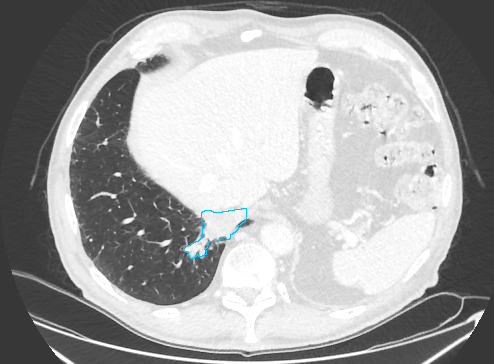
CT of the chest with intravenous contrast, transverse slice, lung window (level -600, width 1500 HU).
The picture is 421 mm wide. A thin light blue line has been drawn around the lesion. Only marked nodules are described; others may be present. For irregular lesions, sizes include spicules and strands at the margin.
This slice shows a solid mass of about 63 x 31 mm in the lung. It is of uniform soft-tissue density and hides the vessels within it.